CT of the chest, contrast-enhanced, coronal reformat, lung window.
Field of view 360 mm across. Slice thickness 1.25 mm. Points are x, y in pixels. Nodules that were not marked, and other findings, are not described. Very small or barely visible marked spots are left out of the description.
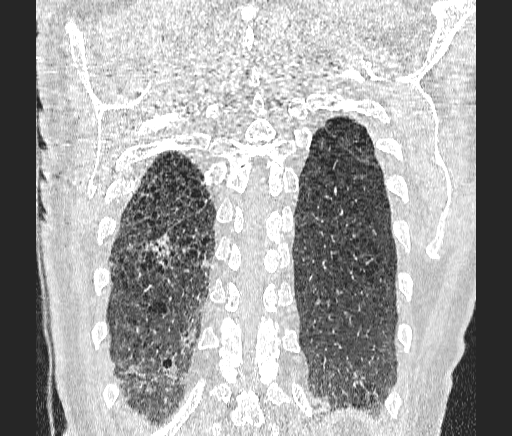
A nodule is seen in the right lung; it measures about 0.3 x 0.3 cm on this plane. Location on the image: (200, 265).